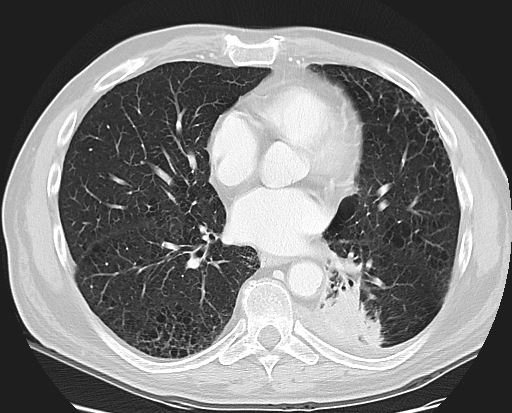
Chest CT with intravenous contrast, axial image, lung window settings.
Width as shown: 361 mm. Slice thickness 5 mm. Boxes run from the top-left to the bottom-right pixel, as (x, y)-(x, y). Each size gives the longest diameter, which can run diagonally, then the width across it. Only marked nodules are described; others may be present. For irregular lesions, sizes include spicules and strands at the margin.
FINDINGS: This slice shows a lobulated or irregular solid mass of about 75 by 58 mm in the left lung, posteriorly. It is dense throughout, with no ground-glass part. Location on the image: (300, 265)-(399, 357).